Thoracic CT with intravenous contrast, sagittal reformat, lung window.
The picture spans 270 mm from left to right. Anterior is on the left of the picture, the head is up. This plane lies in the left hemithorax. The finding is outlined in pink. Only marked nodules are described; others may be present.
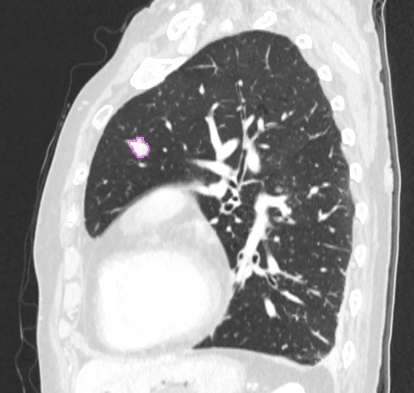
Solid pulmonary nodule in the left upper lobe, anterior, about 13 x 11 mm.